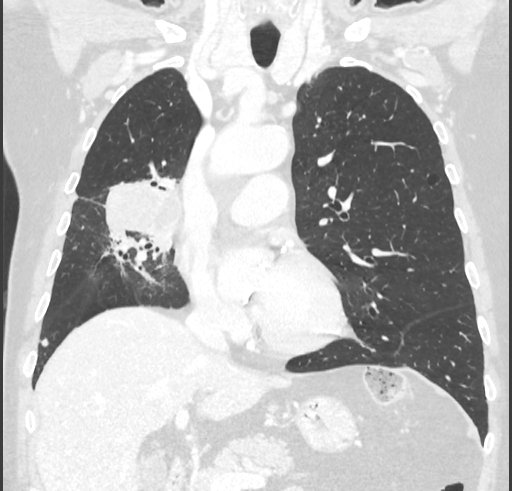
CT of the chest, coronal reformat, lung window.
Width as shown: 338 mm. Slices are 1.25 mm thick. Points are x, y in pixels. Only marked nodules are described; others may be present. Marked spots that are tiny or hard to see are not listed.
On this image: This plane shows a nodule of about 6 x 4 mm in the lower zone of the right lung. Location on the image: (45, 343).
Conclusion: Nodule in the right lower zone, 6 mm.